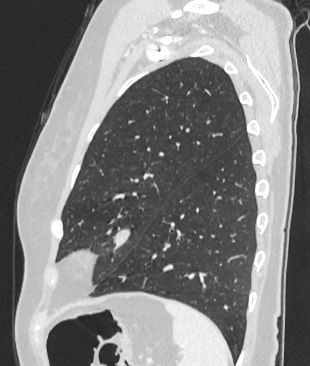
CT of the chest with intravenous contrast, sagittal reformatted image, lung window.
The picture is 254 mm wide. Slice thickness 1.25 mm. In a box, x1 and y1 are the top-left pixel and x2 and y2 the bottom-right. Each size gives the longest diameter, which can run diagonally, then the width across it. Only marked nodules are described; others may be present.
- Findings: A solid nodule is seen in the lower zone; it measures about 16 by 10 mm on this plane.
- Appearance: It is dense throughout, with no ground-glass part.
- Position: Its bounding box is x1=116 y1=229 x2=130 y2=245.
- Impression: Solid nodule in the lower lung, 16 mm.